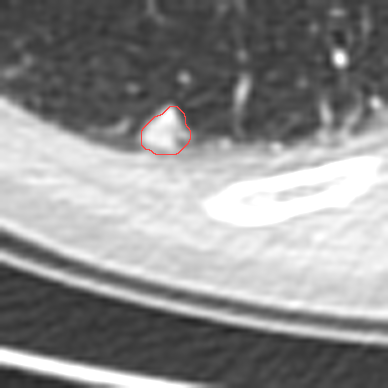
CT of the chest, transverse slice, magnified, lung window settings.
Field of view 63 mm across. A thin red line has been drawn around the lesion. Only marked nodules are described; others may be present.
- Findings: There is a solid nodule in the lung, measuring about 0.8 x 0.7 cm.